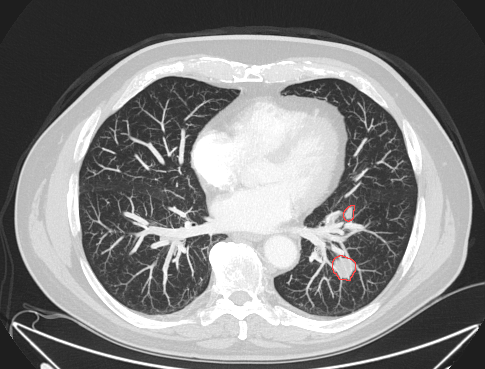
Thoracic CT, 11 mm axial MIP, lung window (level -450, width 1500 HU).
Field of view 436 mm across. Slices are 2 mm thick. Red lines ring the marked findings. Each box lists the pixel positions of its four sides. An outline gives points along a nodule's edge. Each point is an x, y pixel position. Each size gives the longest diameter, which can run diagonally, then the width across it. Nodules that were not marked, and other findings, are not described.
This projection shows two pulmonary nodules. (1) 23 x 20 mm solid nodule in the lower zone of the left lung, posterior, outline (340, 256) (336, 258) (333, 262) (334, 271) (337, 273) (340, 278) (349, 279) (349, 277) (354, 270) (354, 263) (351, 260). (2) 14 x 8 mm solid nodule in the left lower lung, within left=344, top=206, right=353, bottom=220.